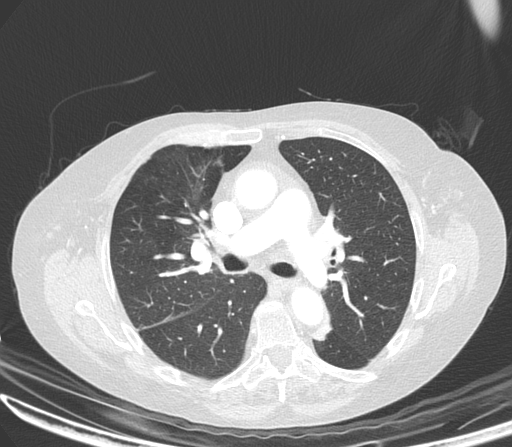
CT of the chest with intravenous contrast, five axial slices from top to bottom, lung window (level -600, width 1500 HU).
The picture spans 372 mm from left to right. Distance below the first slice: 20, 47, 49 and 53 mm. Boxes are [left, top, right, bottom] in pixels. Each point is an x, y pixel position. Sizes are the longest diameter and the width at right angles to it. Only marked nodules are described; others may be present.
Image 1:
No marked nodule on this slice.
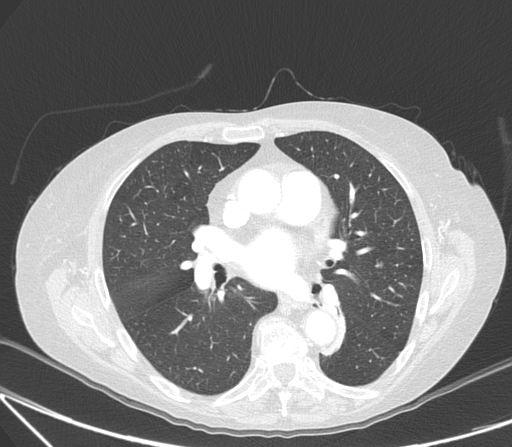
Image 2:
This slice shows a nodule of about 7 x 5 mm in the left mid lung, away from the chest wall. Position: [375, 262, 384, 268].
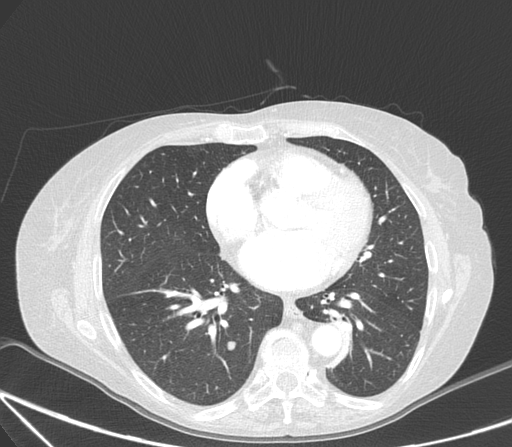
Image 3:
This slice shows a solid nodule of about 7 mm in the right lower zone, posteriorly, away from the chest wall. It is dense throughout, with no ground-glass part. It lies within [228, 342, 236, 350].
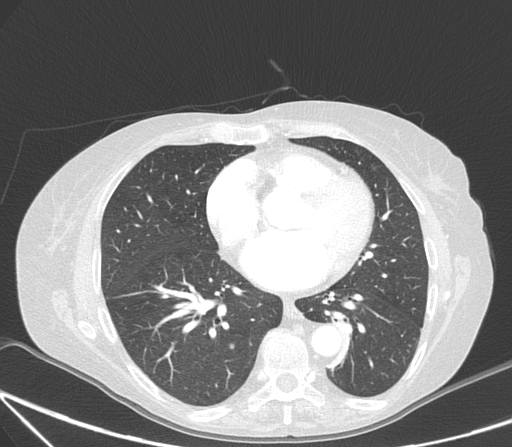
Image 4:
This slice shows a solid nodule of about 5 mm in the right lower lung, posteriorly. It is larger on the slices above. Position: (232, 346).
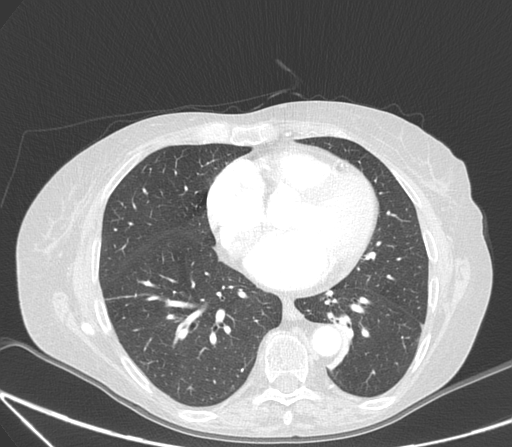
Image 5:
No nodule is marked on this slice.
Impression: These slices show two nodules, one in each lung.